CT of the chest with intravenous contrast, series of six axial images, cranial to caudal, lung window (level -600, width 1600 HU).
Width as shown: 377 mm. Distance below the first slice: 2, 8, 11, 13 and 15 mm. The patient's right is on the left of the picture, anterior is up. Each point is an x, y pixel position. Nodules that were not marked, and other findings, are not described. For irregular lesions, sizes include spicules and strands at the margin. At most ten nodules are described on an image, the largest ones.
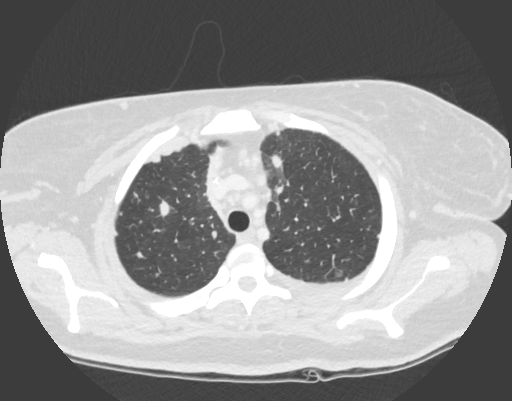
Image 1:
There are seven pulmonary nodules on this slice. (1) 6 x 4 mm lung nodule in the right apical zone, posteriorly, at (139, 254). (2) 4 mm lung nodule in the right apical lung, posterior, at (156, 275). (3) Lung nodule, 14 x 7 mm, in the right apical lung, away from the chest wall, at (164, 208). (4) Lung nodule, 6 mm, in the right apical zone, at (215, 234). (5) 13 x 7 mm lung nodule in the left upper zone, anterior, at (278, 162). (6) Lung nodule, 10 x 4 mm, in the left upper zone, at (278, 205). (7) 9 x 5 mm lung nodule in the left upper zone, at (279, 189).
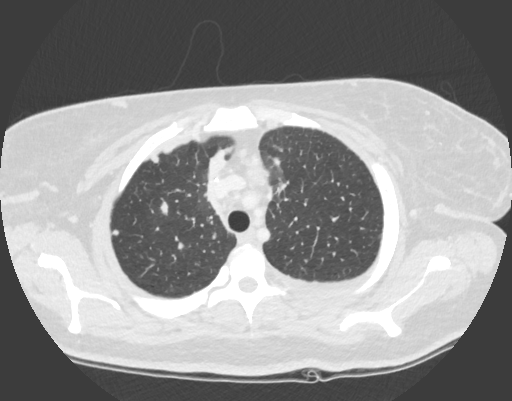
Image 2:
This slice shows at least nine nodules. (1) 5 mm lung nodule in the right apical zone, against the costal pleura, at (116, 233). (2) Lung nodule, 6 mm, in the right apical lung, anteriorly, in contact with the chest wall pleura, at (156, 161). (3) Lung nodule, 11 x 8 mm, in the right apical zone, at (164, 208). (4) 13 x 6 mm irregular nodule or cluster of touching nodules in the apical zone of the right lung, surrounded by aerated lung, at (181, 247). (5) Lung nodule, 4 mm, in the apical zone of the right lung, at (215, 235). (6) Lung nodule, 28 x 11 mm, in the right upper lung, anteriorly, abutting the mediastinal or hilar structures, at (218, 159). (7) Lung nodule, 10 x 5 mm, in the upper zone of the left lung, anteriorly, at (277, 162). (8) 4 mm lung nodule in the left upper zone, anteriorly, at (282, 150). (9) 13 x 7 mm lung nodule in the left upper lung, at (282, 186).
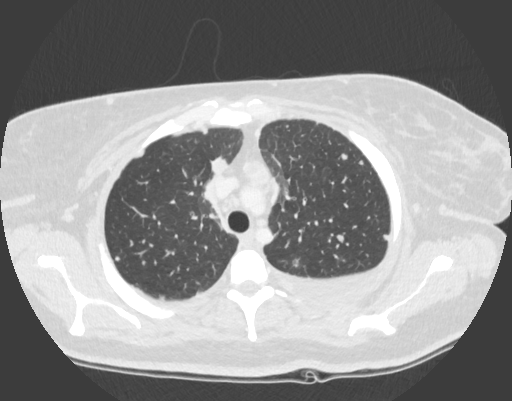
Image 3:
Nine nodules are seen on this slice. (1) Lung nodule, 4 mm, in the right upper zone, posterior, in contact with the chest wall pleura, at (117, 260). (2) 4 mm lung nodule in the upper zone of the right lung, posteriorly, at (162, 298). (3) 4 mm lung nodule in the upper zone of the right lung, anteriorly, against the costal pleura, at (205, 131). (4) Lung nodule, 15 x 14 mm, in the right upper zone, anterior, at (218, 165). (5) 7 x 5 mm lung nodule in the left upper zone, posteriorly, at (295, 262). (6) Lung nodule, 8 mm, in the left upper lung, posteriorly, surrounded by aerated lung, at (340, 238). (7) Lung nodule, 6 mm, in the left upper lung, anterior, subpleural, at (345, 156). (8) 5 mm lung nodule in the left upper zone, anterior, close to the pleura, at (361, 162). (9) 5 mm lung nodule in the left upper zone, posteriorly, at (386, 237).
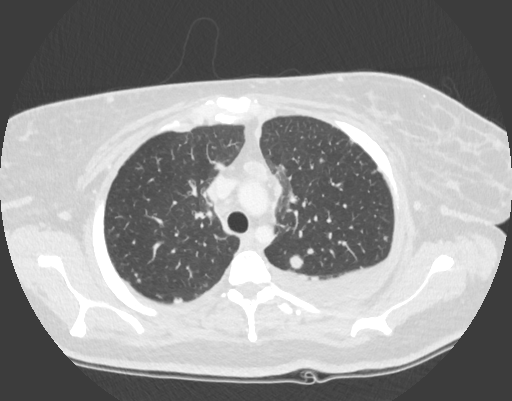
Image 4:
This slice shows at least seven nodules. (1) 10 x 4 mm irregular nodule or cluster of touching nodules in the right upper zone, posterior, peripheral, at (135, 274). (2) Lung nodule, 9 x 4 mm, in the right upper zone, posteriorly, abutting the pleura, at (176, 300). (3) Lung nodule, 9 x 6 mm, in the right upper lung, anterior, at (219, 166). (4) Lung nodule, 11 x 10 mm, in the upper zone of the left lung, posteriorly, at (297, 262). (5) Lung nodule, 6 mm, in the left upper lung, posteriorly, away from the chest wall, at (310, 251). (6) 6 x 3 mm lung nodule in the upper zone of the left lung, posterior, at (344, 243). (7) 4 mm lung nodule in the left upper lung, posteriorly, at (385, 239).
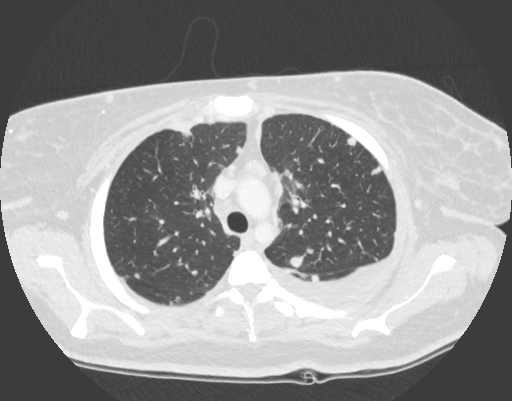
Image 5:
This slice shows at least nine nodules. (1) 7 x 5 mm cluster of touching nodules or irregular nodule in the right upper lung, posterior, in contact with the chest wall pleura, at (177, 299). (2) 7 mm solid lung nodule in the right upper lung, anterior, at (187, 134). (3) Lung nodule, 7 mm, anterior, at (239, 149). (4) 10 x 7 mm lung nodule in the upper zone of the left lung, posterior, at (296, 262). (5) 6 mm lung nodule in the upper zone of the left lung, posteriorly, at (304, 275). (6) 5 mm lung nodule in the left upper lung, posteriorly, at (310, 252). (7) Lung nodule, 6 mm, in the upper zone of the left lung, posteriorly, at (315, 277). (8) Lung nodule, 8 mm, in the upper zone of the left lung, anterior, abutting the pleura, at (352, 141). (9) Lung nodule, 9 x 6 mm, in the upper zone of the left lung, in contact with the chest wall pleura, at (379, 170).
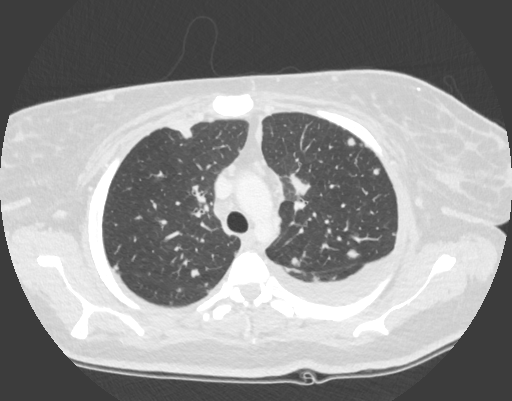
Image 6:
At least 12 nodules are seen on this slice. (1) 5 x 3 mm lung nodule in the upper zone of the right lung, posterior, at (179, 290). (2) 12 x 8 mm solid lung nodule in the right upper zone, anteriorly, at (187, 134). (3) 7 mm lung nodule in the right upper zone, posteriorly, surrounded by aerated lung, at (194, 273). (4) Lung nodule, 5 mm, in the right upper zone, posterior, at (207, 284). (5) Lung nodule, 9 x 6 mm, in the left upper zone, posterior, at (295, 262). (6) 19 x 12 mm irregular nodule or cluster of touching nodules in the left upper zone, at (301, 189). (7) Lung nodule, 6 x 2 mm, in the left upper zone, posterior, at (316, 279). (8) Lung nodule, 6 mm, in the left upper lung, anteriorly, at (352, 142). (9) 9 x 6 mm lung nodule in the left upper zone, posteriorly, at (353, 254). (10) Lung nodule, 7 x 5 mm, in the left upper zone, at (377, 171).
Impression: Multiple pulmonary nodules in both lungs.